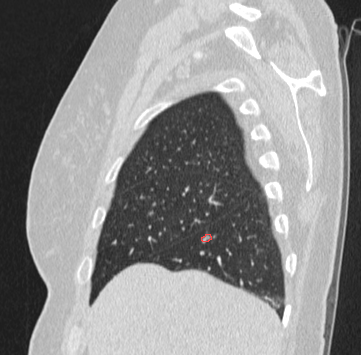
CT of the chest, contrast-enhanced, sagittal reformatted image, lung window.
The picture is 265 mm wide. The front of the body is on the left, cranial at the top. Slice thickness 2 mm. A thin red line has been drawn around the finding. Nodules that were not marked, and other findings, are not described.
FINDINGS: A part-solid nodule is seen in the lower lung; it measures about 6 x 4 mm on this plane. It has both a ground-glass part and a denser solid part.